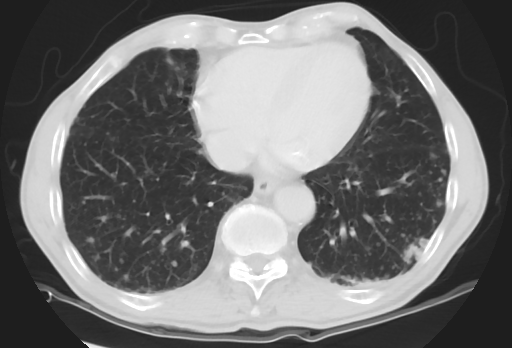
Thoracic CT with intravenous contrast, series of seven axial images, cranial to caudal, lung window settings.
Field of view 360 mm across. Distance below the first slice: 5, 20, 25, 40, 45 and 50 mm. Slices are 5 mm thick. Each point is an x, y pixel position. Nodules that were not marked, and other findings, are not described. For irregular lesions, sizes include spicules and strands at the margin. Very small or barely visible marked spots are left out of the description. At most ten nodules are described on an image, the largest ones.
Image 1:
This slice shows at least 11 nodules. (1) Pulmonary nodule, 7 by 4 mm, in the basal zone of the right lung, posteriorly, subpleural, at (89, 240). (2) 6 mm pulmonary nodule in the basal zone of the right lung, posteriorly, close to the pleura, at (96, 257). (3) Pulmonary nodule, 5 mm, in the right basal zone, posterior, surrounded by aerated lung, at (121, 261). (4) 6 mm pulmonary nodule in the right basal zone, posteriorly, at (127, 276). (5) 6 mm pulmonary nodule in the right basal zone, posterior, at (174, 263). (6) Elongated, band-like lesion, 42 by 7 mm, in the left basal zone, posteriorly, at (354, 280). (7) 25 by 13 mm lesion in the left basal lung, posterior, at (414, 250). (8) Pulmonary nodule, 6 by 4 mm, in the left lower lung, posteriorly, at (435, 221). (9) 6 by 4 mm pulmonary nodule in the lower zone of the left lung, against the costal pleura, at (439, 204). (10) 14 by 8 mm irregular nodule or cluster of touching nodules in the left lower lung, against the costal pleura, at (443, 171).
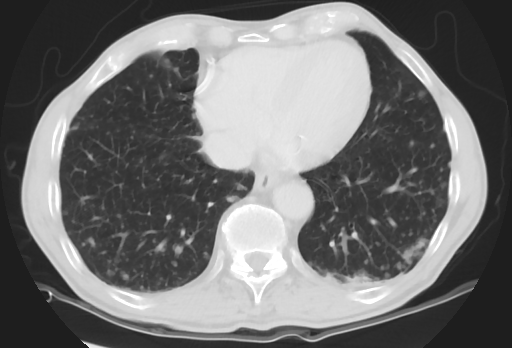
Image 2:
At least ten lesions are seen on this slice. (1) 17 by 6 mm cluster of touching nodules or irregular nodule in the basal zone of the right lung, posteriorly, peripheral, at (124, 275). (2) Pulmonary nodule, 5 mm, in the right basal lung, posterior, at (176, 264). (3) 8 mm pulmonary nodule in the basal zone of the right lung, posterior, surrounded by aerated lung, at (179, 249). (4) 5 mm pulmonary nodule in the right basal zone, posteriorly, at (206, 256). (5) 10 by 8 mm cluster of touching nodules or irregular nodule in the right basal zone, at (234, 199). (6) 76 by 20 mm band-like opacity in the left basal zone, posteriorly, against the costal pleura, at (411, 254). (7) 4 mm pulmonary nodule in the left lower lung, away from the chest wall, at (412, 141). (8) Pulmonary nodule, 8 mm, in the left lower lung, anterior, at (422, 94). (9) Pulmonary nodule, 5 mm, in the left lower lung, subpleural, at (432, 146). (10) 6 by 3 mm pulmonary nodule in the left lower lung, abutting the pleura, at (450, 162).
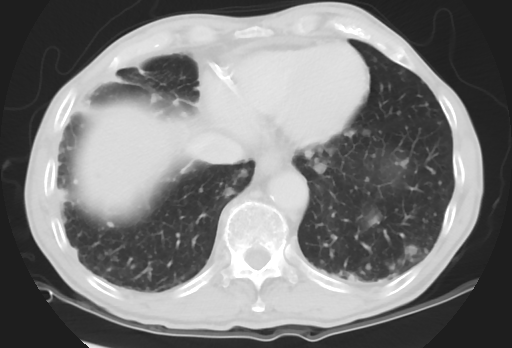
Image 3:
At least 11 nodules are seen on this slice. (1) 23 by 8 mm irregular nodule or cluster of touching nodules in the basal zone of the left lung, at (309, 155). (2) 13 by 10 mm pulmonary nodule in the left basal lung, at (319, 167). (3) 8 by 4 mm pulmonary nodule in the basal zone of the left lung, at (350, 134). (4) Cluster of touching nodules or irregular nodule, 15 by 11 mm, in the basal zone of the left lung, posterior, at (352, 276). (5) 8 by 6 mm pulmonary nodule in the basal zone of the left lung, at (367, 133). (6) 4 mm pulmonary nodule in the left basal lung, surrounded by aerated lung, at (368, 179). (7) 11 by 7 mm pulmonary nodule in the left basal zone, posterior, at (376, 219). (8) 9 by 6 mm pulmonary nodule in the left basal zone, away from the chest wall, at (405, 164). (9) 26 by 13 mm cluster of touching nodules or irregular nodule in the basal zone of the left lung, posterior, at (410, 251). (10) Pulmonary nodule, 4 mm, in the left basal lung, posterior, at (426, 251).
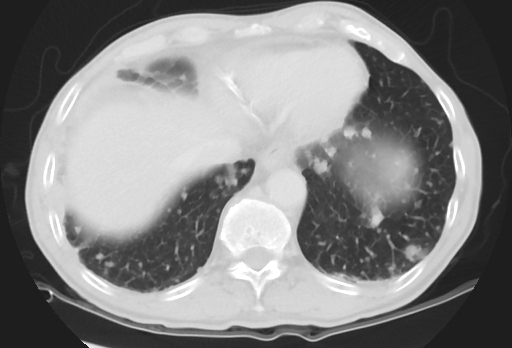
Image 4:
This slice shows many nodules. (1) 7 by 5 mm pulmonary nodule in the basal zone of the right lung, posteriorly, at (77, 231). (2) 12 by 5 mm cluster of touching nodules or irregular nodule in the basal zone of the right lung, at (185, 195). (3) 20 by 17 mm irregular nodule or cluster of touching nodules in the right basal lung, at (230, 179). (4) 20 by 14 mm cluster of touching nodules or irregular nodule in the basal zone of the left lung, at (319, 167). (5) Pulmonary nodule, 9 mm, in the basal zone of the left lung, at (331, 151). (6) Pulmonary nodule, 12 by 11 mm, in the left basal lung, at (351, 132). (7) Pulmonary nodule, 9 mm, in the basal zone of the left lung, surrounded by aerated lung, at (367, 133). (8) Irregular nodule or cluster of touching nodules, 18 by 13 mm, in the basal zone of the left lung, posteriorly, surrounded by aerated lung, at (377, 218). (9) 16 by 10 mm lesion in the left basal lung, posterior, at (412, 249). (10) Pulmonary nodule, 8 by 4 mm, in the basal zone of the left lung, at (416, 206).
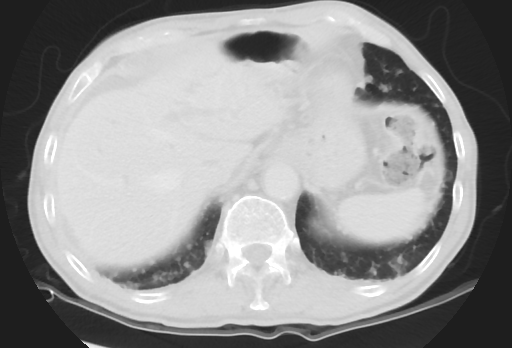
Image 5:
This slice shows at least ten nodules. (1) Cluster of touching nodules or irregular nodule, 29 by 10 mm, in the basal zone of the right lung, at (164, 276). (2) 5 mm pulmonary nodule in the basal zone of the right lung, at (179, 259). (3) 6 by 4 mm pulmonary nodule in the right basal zone, at (190, 246). (4) 13 by 6 mm pulmonary nodule in the basal zone of the right lung, at (207, 243). (5) 8 by 4 mm pulmonary nodule in the basal zone of the left lung, posterior, peripheral, at (343, 255). (6) Pulmonary nodule, 6 by 4 mm, in the left basal lung, anteriorly, at (370, 79). (7) Pulmonary nodule, 9 by 7 mm, in the left basal lung, posteriorly, at (374, 270). (8) 9 by 7 mm pulmonary nodule in the left basal lung, anteriorly, at (383, 87). (9) 8 by 4 mm pulmonary nodule in the basal zone of the left lung, anteriorly, close to the pleura, at (398, 73). (10) 17 by 16 mm lesion in the left basal zone, posterior, at (399, 265).
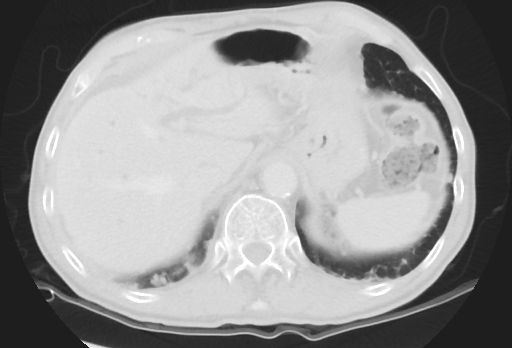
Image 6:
This slice shows at least three lesions. (1) Elongated opacity, 40 by 12 mm, in the basal zone of the right lung, at (164, 279). (2) Pulmonary nodule, 12 by 6 mm, in the right basal lung, at (207, 245). (3) 15 by 9 mm pulmonary nodule in the left basal zone, posteriorly, against the costal pleura, at (371, 276).
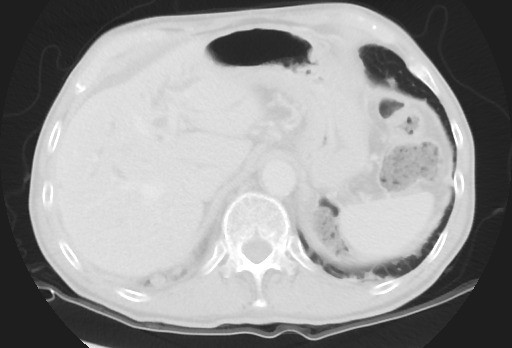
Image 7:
Four nodules are seen on this slice. (1) 12 by 7 mm lesion in the right basal zone, at (157, 281). (2) 7 by 4 mm pulmonary nodule in the basal zone of the left lung, posterior, at (352, 277). (3) Pulmonary nodule, 16 by 6 mm, in the left basal lung, posterior, against the costal pleura, at (369, 275). (4) Pulmonary nodule, 10 by 8 mm, in the basal zone of the left lung, anterior, at (391, 80).
Impression: These slices show multiple lesions in both lungs.